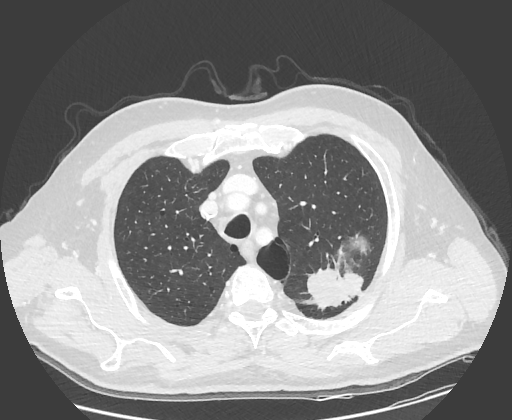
Chest CT, three axial slices from top to bottom, lung window.
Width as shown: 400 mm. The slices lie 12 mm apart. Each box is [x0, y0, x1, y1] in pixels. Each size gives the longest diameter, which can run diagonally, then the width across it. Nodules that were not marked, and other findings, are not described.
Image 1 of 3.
This slice shows a solid mass of about 4.3 x 3.0 cm in the left upper lung, posteriorly. Position: [309, 270, 363, 308].
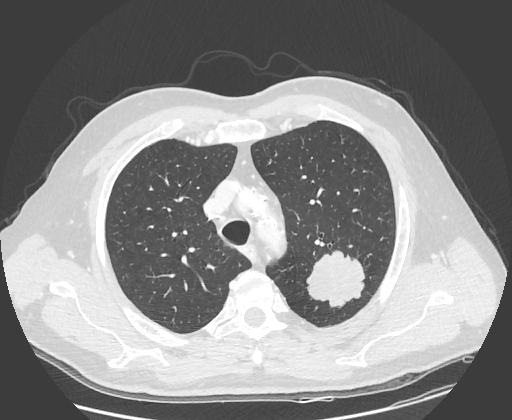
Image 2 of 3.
The mass measures about 4.6 x 4.2 cm here. It is largest on this slice. It is dense throughout, with no ground-glass part. Its bounding box is [307, 252, 363, 305].
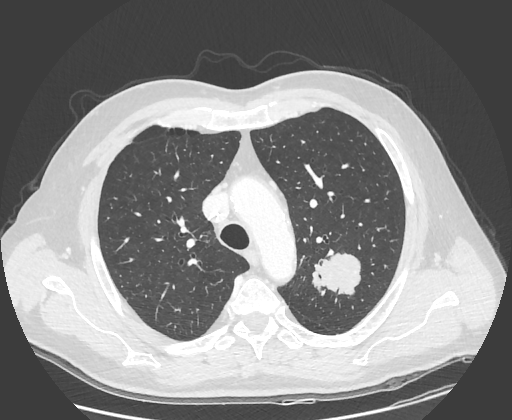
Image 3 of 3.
About 3.9 x 3.3 cm here. Position: [313, 254, 359, 293].
Summary: Solid mass in the left upper zone, up to 4.6 cm on these images.